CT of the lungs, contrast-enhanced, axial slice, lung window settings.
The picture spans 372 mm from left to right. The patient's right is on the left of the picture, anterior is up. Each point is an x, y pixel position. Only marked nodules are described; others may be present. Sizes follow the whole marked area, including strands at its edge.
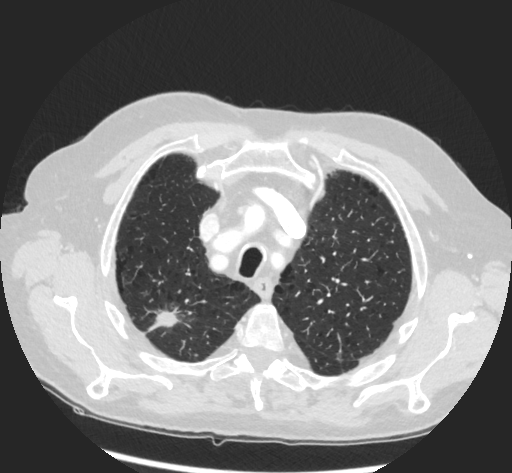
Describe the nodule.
An irregular solid lung nodule is seen in the right upper lobe, posterior, peripheral; it measures about 21 x 11 mm on this slice.
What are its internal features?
It is dense throughout, with no ground-glass part.
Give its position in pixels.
Position: (165, 318).